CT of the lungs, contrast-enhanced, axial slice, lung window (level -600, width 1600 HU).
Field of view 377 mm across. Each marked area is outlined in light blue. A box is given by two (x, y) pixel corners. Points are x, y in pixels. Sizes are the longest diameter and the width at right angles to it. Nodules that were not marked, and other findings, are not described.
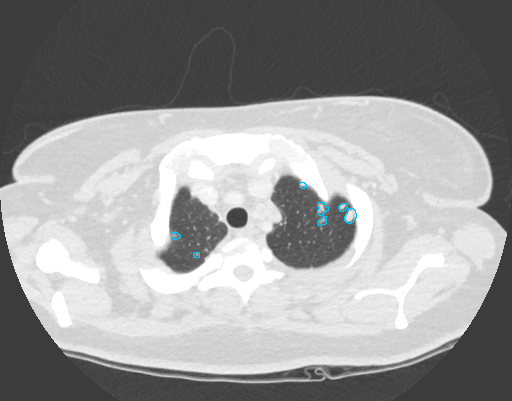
FINDINGS: This slice shows at least seven nodules. (1) Nodule, 6 by 4 mm, in the upper zone of the right lung, within (172, 233)-(179, 238). (2) 4 mm nodule in the right upper zone, posterior, at (196, 254). (3) Nodule, 4 mm, in the left upper lung, anterior, at (302, 185). (4) 9 mm cluster of touching nodules or irregular nodule in the left upper lung, within (318, 203)-(327, 214). (5) Nodule, 7 by 4 mm, in the left upper lung, away from the chest wall, within (318, 217)-(325, 224). (6) Nodule, 6 mm, in the left upper zone, in contact with the chest wall pleura, within (339, 204)-(346, 210). (7) 10 by 7 mm nodule in the left upper lung, abutting the pleura, within (345, 209)-(355, 222).
IMPRESSION: Multiple pulmonary nodules in both lungs, up to 10 mm here.